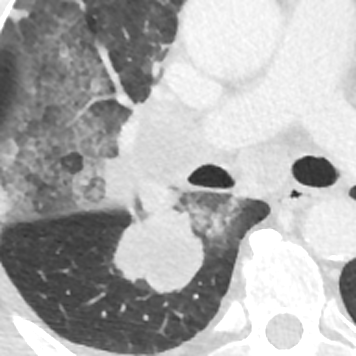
CT of the chest, axial slice, magnified, lung window (level -500, width 1500 HU).
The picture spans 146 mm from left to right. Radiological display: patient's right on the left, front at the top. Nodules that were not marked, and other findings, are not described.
There is a solid mass in the lung, abutting the mediastinal or hilar structures, measuring about 37 x 33 mm. It is of uniform soft-tissue density and hides the vessels within it.